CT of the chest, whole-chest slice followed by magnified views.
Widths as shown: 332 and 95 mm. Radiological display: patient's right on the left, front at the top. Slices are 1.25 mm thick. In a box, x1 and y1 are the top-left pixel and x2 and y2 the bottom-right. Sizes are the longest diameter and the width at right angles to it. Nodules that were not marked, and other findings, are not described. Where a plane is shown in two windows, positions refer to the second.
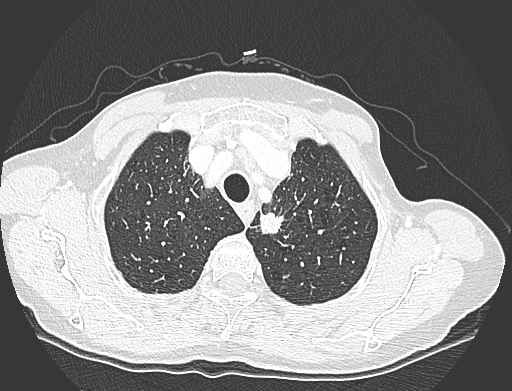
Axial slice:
This slice shows a solid nodule of about 16 by 15 mm in the left upper lung. Position: x1=261 y1=214 x2=282 y2=233.
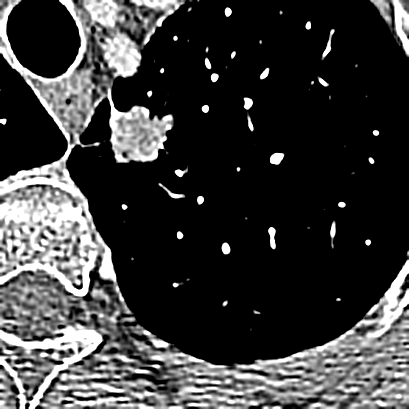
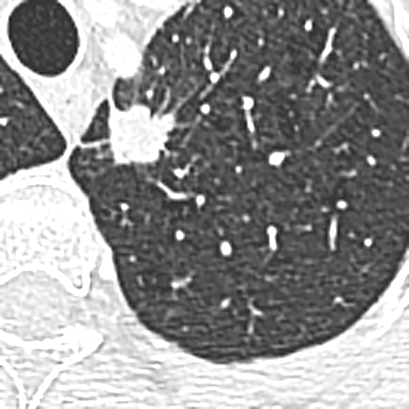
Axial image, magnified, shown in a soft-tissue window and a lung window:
Solid nodule in the left upper lung, about 16 by 15 mm. It lies within x1=111 y1=109 x2=171 y2=163.
Summary: Solid nodule in the left upper zone, up to 16 mm on these images.